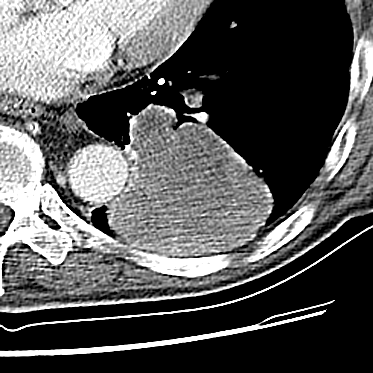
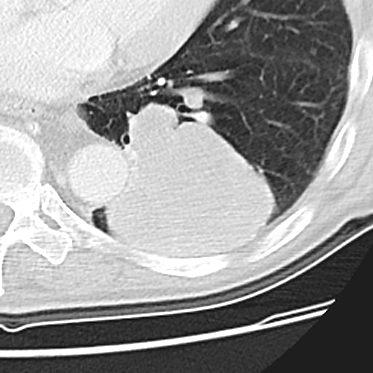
CT of the chest, targeted transverse slice, shown in a soft-tissue window and a lung window.
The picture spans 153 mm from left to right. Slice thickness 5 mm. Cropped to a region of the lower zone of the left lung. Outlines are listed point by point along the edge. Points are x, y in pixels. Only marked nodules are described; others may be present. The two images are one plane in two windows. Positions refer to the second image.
On this image: Two lesions are seen on this slice. (1) Solid mass, 7.1 x 6.2 cm, in the lower zone of the left lung, outline (133, 115) (126, 177) (107, 207) (111, 236) (138, 249) (202, 256) (245, 244) (264, 227) (275, 196) (237, 145) (202, 123) (176, 122) (169, 105). (2) Nodule, 1.1 x 0.8 cm, in the left lung, away from the chest wall, outline (181, 93) (181, 99) (188, 107) (202, 106) (205, 102) (199, 91) (187, 90).
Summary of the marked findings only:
Two pulmonary lesions, the largest 7.1 cm on this slice.